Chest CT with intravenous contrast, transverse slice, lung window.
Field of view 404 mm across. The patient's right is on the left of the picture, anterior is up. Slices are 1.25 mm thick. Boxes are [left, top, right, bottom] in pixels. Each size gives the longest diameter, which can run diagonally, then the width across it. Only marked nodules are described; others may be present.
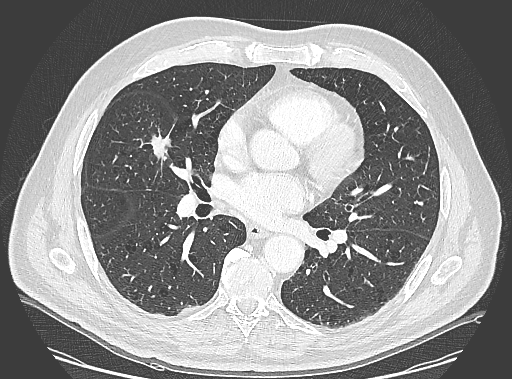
Solid lung mass in the right lung, about 2.2 x 1.6 cm. It is larger on the slices below. Its bounding box is [151, 133, 171, 160].